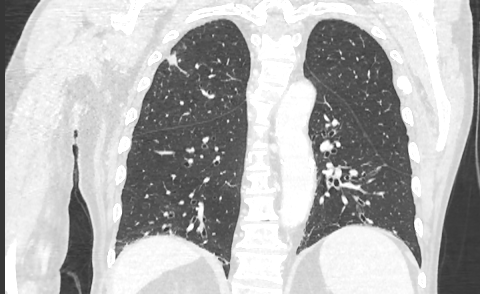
Chest CT, contrast-enhanced, coronal reformat, lung window settings.
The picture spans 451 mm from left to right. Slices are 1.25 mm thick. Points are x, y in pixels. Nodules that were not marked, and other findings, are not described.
- Findings: Solid nodule in the right upper lung, about 10 by 9 mm.
- Appearance: It is dense throughout, with no ground-glass part.
- Position: (172, 60).